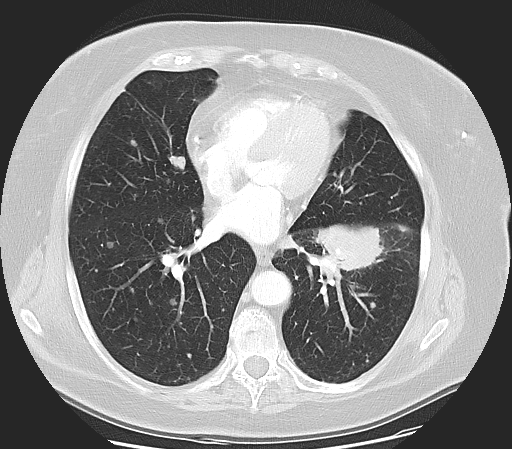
Chest CT, axial image, lung window settings.
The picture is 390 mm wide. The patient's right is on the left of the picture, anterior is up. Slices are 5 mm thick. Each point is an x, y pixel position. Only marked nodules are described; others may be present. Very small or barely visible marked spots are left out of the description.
Description: This slice shows at least nine lesions. (1) 5 mm nodule in the right lung, surrounded by aerated lung, at (110, 245). (2) 6 x 4 mm nodule in the right lung, anteriorly, away from the chest wall, at (133, 142). (3) 5 mm nodule in the right lung, surrounded by aerated lung, at (160, 221). (4) Nodule, 6 mm, in the right lung, posterior, away from the chest wall, at (173, 303). (5) Solid nodule, 14 x 11 mm, in the right lung, at (180, 162). (6) 3 mm nodule in the right lung, posteriorly, at (223, 310). (7) 54 x 45 mm solid mass in the left lung, at (349, 248). (8) Nodule, 5 mm, in the lower zone of the left lung, away from the chest wall, at (373, 305). (9) 7 mm nodule in the left lung, at (403, 228).
Summary: Multiple pulmonary lesions in both lungs, up to 54 mm here.